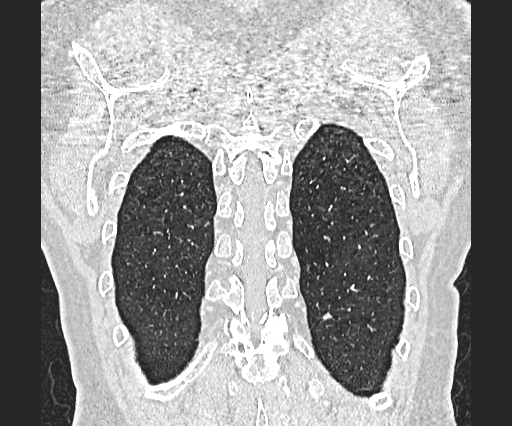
CT of the lungs, contrast-enhanced, coronal reformat, lung window settings.
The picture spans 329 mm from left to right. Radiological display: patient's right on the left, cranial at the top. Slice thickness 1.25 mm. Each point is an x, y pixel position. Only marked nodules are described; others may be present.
Findings: Solid nodule in the left lower lobe, about 0.6 x 0.4 cm. It is dense throughout, with no ground-glass part. Location on the image: (327, 316).